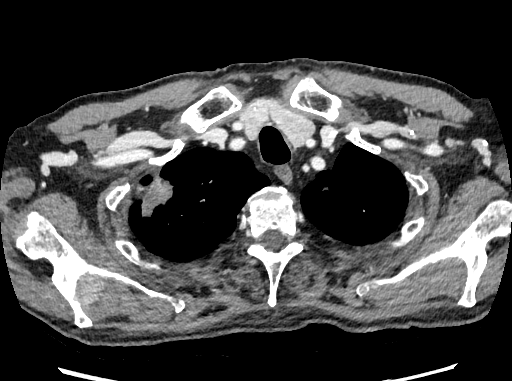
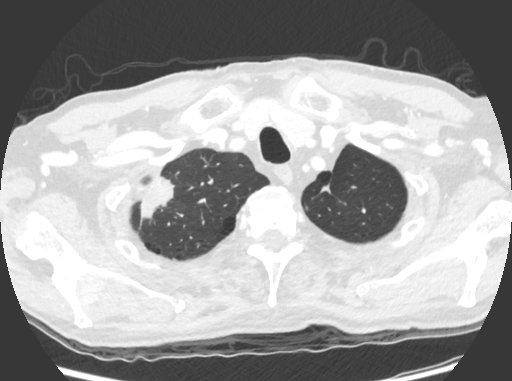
Thoracic CT, contrast-enhanced, transverse slice, mediastinal window, then lung window.
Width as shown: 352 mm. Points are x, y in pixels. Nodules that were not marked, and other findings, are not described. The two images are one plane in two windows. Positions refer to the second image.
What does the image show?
Solid mass in the right upper lobe, in contact with the chest wall pleura, about 3.1 x 2.6 cm.
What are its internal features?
It is of uniform soft-tissue density and hides the vessels within it. On the soft-tissue window it remains visible, about 50 HU.
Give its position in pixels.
It lies at (159, 191).